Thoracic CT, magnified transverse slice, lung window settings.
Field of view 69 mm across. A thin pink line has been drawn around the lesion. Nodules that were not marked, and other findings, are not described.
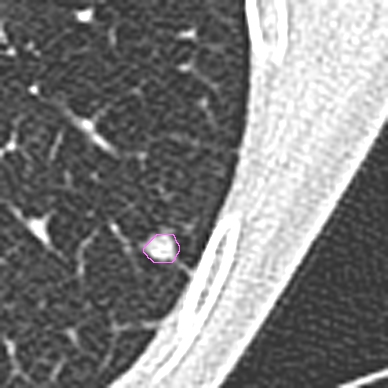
Nodule in the lung, peripheral, about 6 mm.